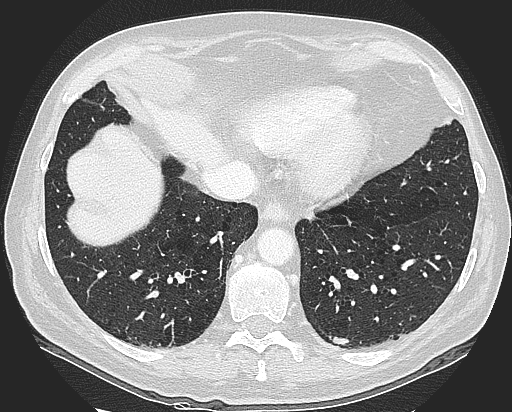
Chest CT, an overview slice, then enlarged views.
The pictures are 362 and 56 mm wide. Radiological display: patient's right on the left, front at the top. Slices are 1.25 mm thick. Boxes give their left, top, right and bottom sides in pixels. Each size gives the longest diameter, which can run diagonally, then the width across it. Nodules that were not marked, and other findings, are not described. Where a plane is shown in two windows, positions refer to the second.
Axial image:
A solid nodule is seen in the left lower lobe, posteriorly, abutting the pleura; it measures about 12 x 5 mm on this slice. Position: left=333, top=338, right=349, bottom=345.
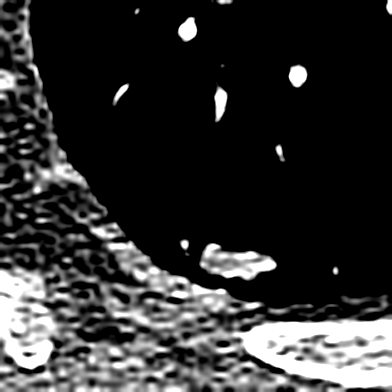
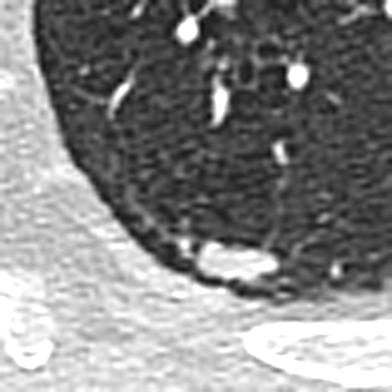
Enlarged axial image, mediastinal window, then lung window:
A solid nodule is seen in the lung, against the costal pleura; it measures about 12 x 5 mm on this slice. It is dense throughout, with no ground-glass part. Location on the image: left=199, top=248, right=282, bottom=285.
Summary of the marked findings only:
Solid nodule in the left lower lobe, up to 12 mm on these images.